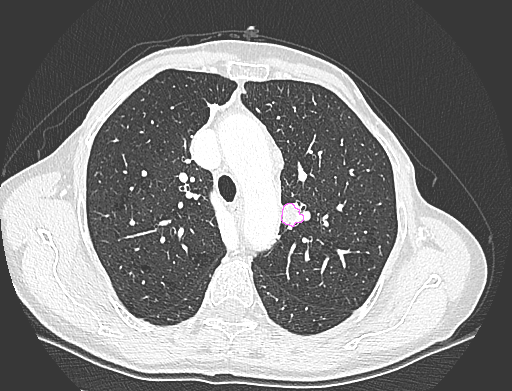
CT of the chest, axial image, lung window (level -600, width 1500 HU).
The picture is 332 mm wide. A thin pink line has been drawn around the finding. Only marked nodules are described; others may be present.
This slice shows a solid lung nodule of about 1.4 x 1.2 cm in the left upper lobe, abutting the mediastinal or hilar structures. It is of uniform soft-tissue density and hides the vessels within it.